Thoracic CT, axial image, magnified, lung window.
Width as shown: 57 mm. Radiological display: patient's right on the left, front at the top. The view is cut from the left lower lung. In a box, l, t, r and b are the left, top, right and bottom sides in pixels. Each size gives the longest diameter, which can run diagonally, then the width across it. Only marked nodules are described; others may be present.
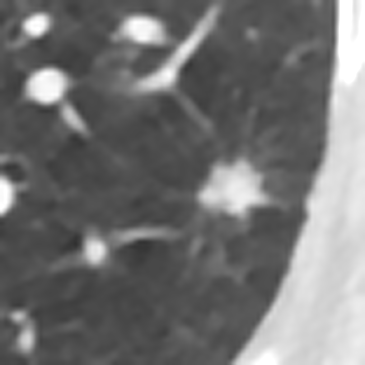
- Findings: There is a solid lung nodule in the left lower zone, close to the pleura, measuring about 1.2 x 1.0 cm.
- Position: l=201, t=159, r=275, b=219.
- Impression: 1.2 cm solid lung nodule in the lower zone of the left lung.